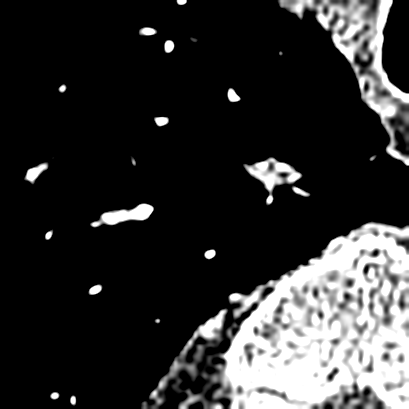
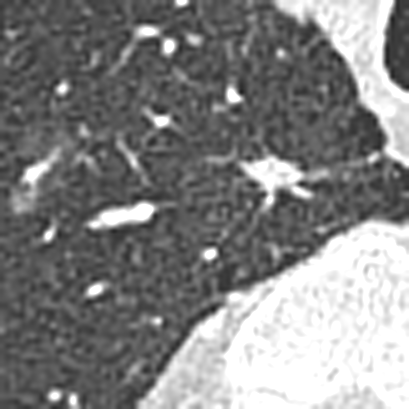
CT of the chest, targeted axial image, shown in a soft-tissue window and a lung window.
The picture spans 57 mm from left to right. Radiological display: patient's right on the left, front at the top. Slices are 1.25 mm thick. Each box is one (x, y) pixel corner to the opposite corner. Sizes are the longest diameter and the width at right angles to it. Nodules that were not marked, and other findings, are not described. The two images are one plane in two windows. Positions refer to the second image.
Description: Solid nodule in the lung, surrounded by aerated lung, about 8 x 5 mm. It is dense throughout, with no ground-glass part. It lies within (245, 157) to (302, 191).
Impression: Solid nodule in the lung, 8 mm.